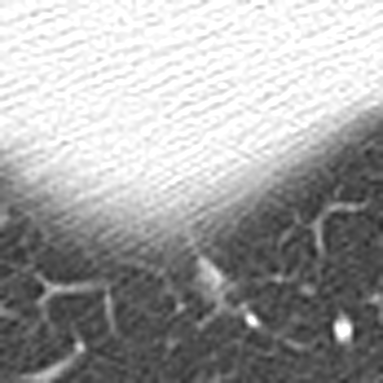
Chest CT, targeted transverse slice, lung window.
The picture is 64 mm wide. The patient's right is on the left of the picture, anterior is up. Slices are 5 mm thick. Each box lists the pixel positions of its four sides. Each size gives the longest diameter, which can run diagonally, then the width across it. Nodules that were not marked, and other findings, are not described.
Description: A nodule is seen in the lung, away from the chest wall; it measures about 9 by 7 mm on this slice. Location on the image: left=194, top=256, right=232, bottom=307.
Impression: 9 mm nodule in the lung.